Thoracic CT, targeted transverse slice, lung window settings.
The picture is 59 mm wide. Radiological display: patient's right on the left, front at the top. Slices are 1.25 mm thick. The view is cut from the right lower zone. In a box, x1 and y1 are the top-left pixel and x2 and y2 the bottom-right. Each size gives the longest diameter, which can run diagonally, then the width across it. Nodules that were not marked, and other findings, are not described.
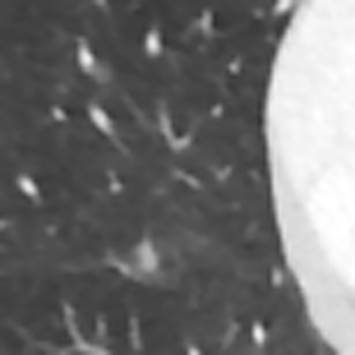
FINDINGS: Nodule in the right lower zone, surrounded by aerated lung, about 6 x 3 mm. Location on the image: x1=143 y1=240 x2=160 y2=274.